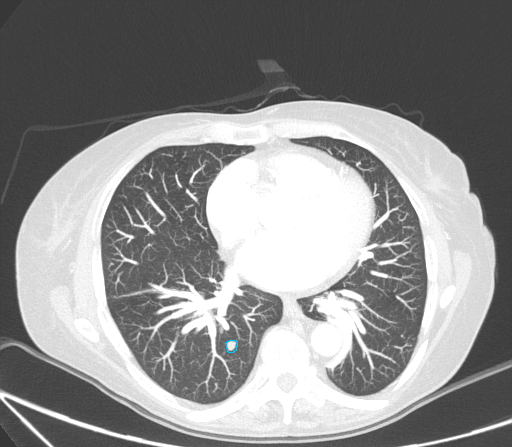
CT of the lungs, contrast-enhanced, axial maximum intensity projection, 9 mm slab, lung window (level -600, width 1500 HU).
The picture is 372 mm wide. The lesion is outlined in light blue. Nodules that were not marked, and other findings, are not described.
There is a solid lung nodule in the right lower lobe, posterior, measuring about 9 mm.